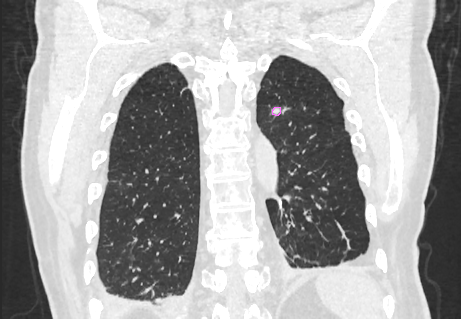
CT of the chest without contrast, coronal reformatted image, lung window.
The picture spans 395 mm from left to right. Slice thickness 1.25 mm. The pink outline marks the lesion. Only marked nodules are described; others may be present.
{"findings": "Solid nodule in the left lung, about 7 by 5 mm.", "appearance": "It is dense throughout, with no ground-glass part."}